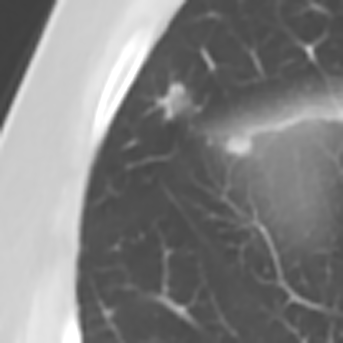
CT of the chest, magnified axial slice, lung window (level -600, width 1600 HU).
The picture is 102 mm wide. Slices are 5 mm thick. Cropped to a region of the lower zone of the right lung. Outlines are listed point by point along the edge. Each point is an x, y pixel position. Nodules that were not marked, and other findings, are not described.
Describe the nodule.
There is a nodule in the right lower lung, measuring about 12 x 9 mm.
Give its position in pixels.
Its outline runs through 186,86 172,82 165,87 158,98 159,117 175,118 192,102.